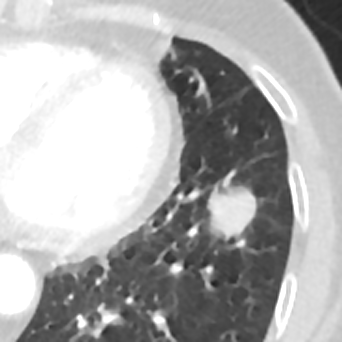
Thoracic CT, magnified axial slice, lung window (level -500, width 1500 HU).
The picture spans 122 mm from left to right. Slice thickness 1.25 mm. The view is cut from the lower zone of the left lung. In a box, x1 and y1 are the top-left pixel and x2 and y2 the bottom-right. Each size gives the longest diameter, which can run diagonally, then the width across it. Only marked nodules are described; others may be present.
FINDINGS: A solid pulmonary nodule is seen in the lower zone of the left lung; it measures about 1.8 x 1.6 cm on this slice. It lies within x1=210 y1=192 x2=255 y2=235.